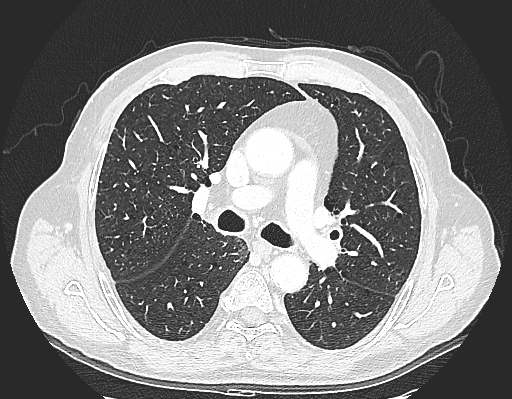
CT of the lungs with intravenous contrast, six axial slices from top to bottom, lung window (level -550, width 1400 HU).
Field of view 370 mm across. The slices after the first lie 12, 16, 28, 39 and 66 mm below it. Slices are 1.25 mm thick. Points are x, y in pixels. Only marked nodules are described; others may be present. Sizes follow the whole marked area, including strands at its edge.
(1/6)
No marked nodule on this slice.
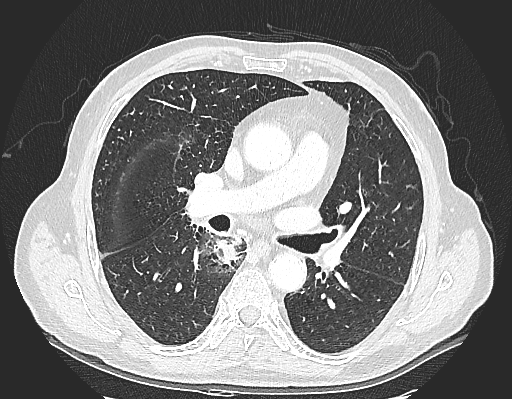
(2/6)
There is a solid mass in the right mid lung, measuring about 2.3 x 2.0 cm. Location on the image: (226, 252).
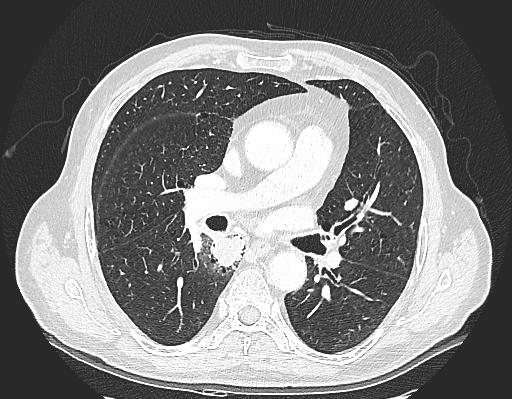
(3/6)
A solid mass is seen in the right mid zone; it measures about 2.7 x 2.6 cm on this slice. It lies at (226, 251).
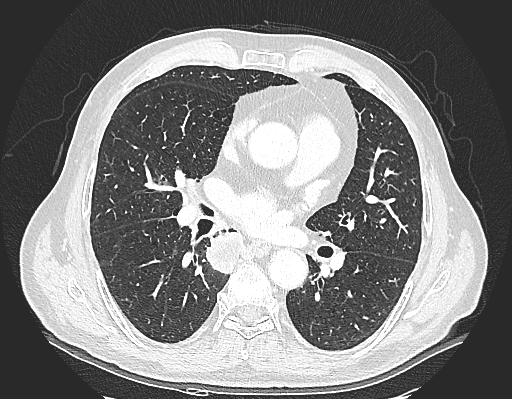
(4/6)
This slice shows a solid mass of about 3.3 x 2.6 cm in the mid zone of the right lung, abutting the mediastinal or hilar structures. It is of uniform soft-tissue density and hides the vessels within it. Location on the image: (225, 249).
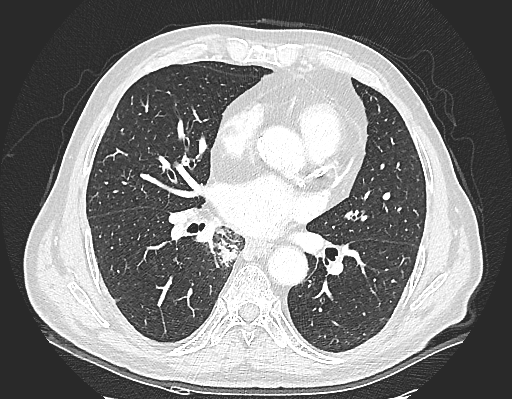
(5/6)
This slice shows a solid mass of about 2.8 x 1.7 cm in the right mid zone. Position: (227, 253).
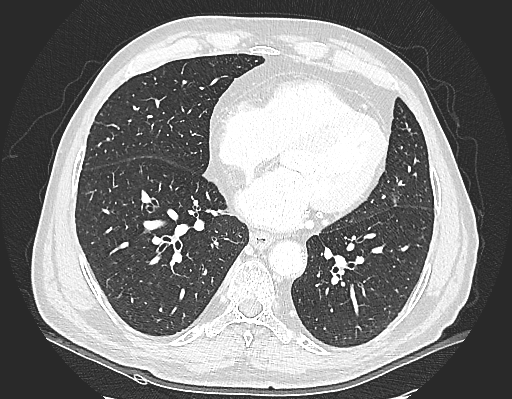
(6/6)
No nodule is marked on this slice.
Summary: Solid mass in the right mid zone, up to 3.3 cm on these images.